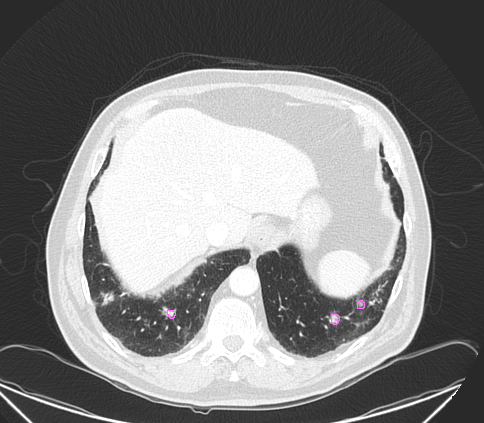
CT of the lungs with intravenous contrast, axial slice, lung window settings.
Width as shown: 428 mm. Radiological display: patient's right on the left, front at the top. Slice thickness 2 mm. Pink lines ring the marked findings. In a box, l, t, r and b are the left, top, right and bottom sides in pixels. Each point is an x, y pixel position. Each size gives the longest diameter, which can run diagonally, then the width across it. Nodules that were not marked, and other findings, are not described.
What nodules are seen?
Three nodules are seen on this slice. (1) Pulmonary nodule, 0.7 x 0.5 cm, in the lower zone of the right lung, posteriorly, within l=168, t=311, r=174, b=317. (2) Solid pulmonary nodule, 0.8 x 0.6 cm, in the left lower lobe, posterior, within l=332, t=315, r=338, b=323. (3) Pulmonary nodule, 0.6 x 0.6 cm, in the lower zone of the left lung, posteriorly, at (360, 305).